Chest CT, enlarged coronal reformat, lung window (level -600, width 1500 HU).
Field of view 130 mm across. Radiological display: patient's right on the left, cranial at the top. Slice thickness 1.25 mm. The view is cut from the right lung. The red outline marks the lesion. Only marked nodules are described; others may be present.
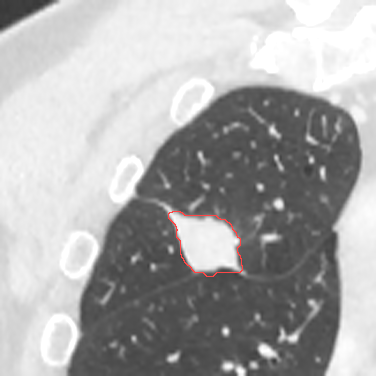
FINDINGS: A solid lung mass is seen in the right lung; it measures about 31 by 20 mm on this plane.